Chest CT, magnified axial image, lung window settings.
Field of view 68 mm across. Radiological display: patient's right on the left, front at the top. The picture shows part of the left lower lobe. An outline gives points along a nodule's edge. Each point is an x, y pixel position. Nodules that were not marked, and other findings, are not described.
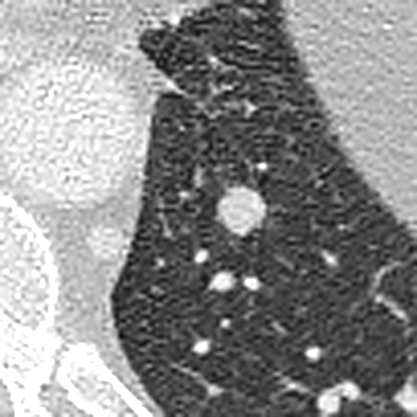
There is a rounded solid nodule in the left lower lobe, surrounded by aerated lung, measuring about 0.9 x 0.8 cm. It is of uniform soft-tissue density and hides the vessels within it. Its outline runs through 236,188 221,202 221,222 229,235 246,240 260,223 265,204 256,193.